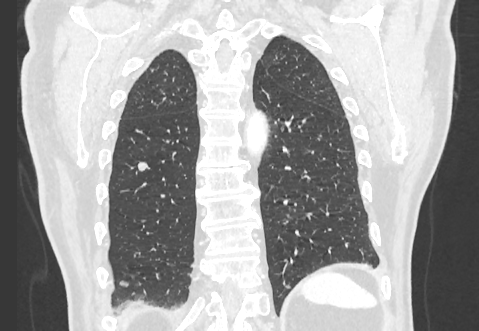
Chest CT, contrast-enhanced, coronal reformat, lung window.
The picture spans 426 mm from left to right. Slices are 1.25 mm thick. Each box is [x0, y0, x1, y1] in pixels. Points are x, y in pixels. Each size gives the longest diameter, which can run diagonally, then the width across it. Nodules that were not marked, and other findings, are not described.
On this image: There are five pulmonary nodules on this plane. (1) Nodule, 0.8 x 0.6 cm, in the lower zone of the right lung, within [120, 280, 128, 285]. (2) Solid nodule, 1.0 x 0.8 cm, in the right mid zone, within [138, 162, 148, 169]. (3) 0.3 x 0.3 cm nodule in the right lower lung, at (187, 286). (4) 0.5 x 0.2 cm solid nodule in the left lower lobe, at (288, 216). (5) Nodule, 0.4 x 0.4 cm, in the lower zone of the left lung, at (289, 286).
IMPRESSION: Multiple pulmonary nodules in both lungs, up to 1.0 cm here.